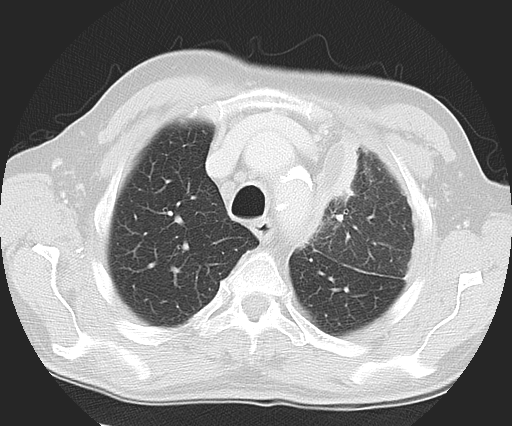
CT of the chest with intravenous contrast, axial image at the level of the upper lung zones, lung window (level -500, width 1500 HU).
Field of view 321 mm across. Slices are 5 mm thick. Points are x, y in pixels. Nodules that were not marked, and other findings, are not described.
- Findings: Solid lung mass in the left upper lobe, anteriorly, about 4.5 x 2.1 cm.
- Position: It lies at (341, 165).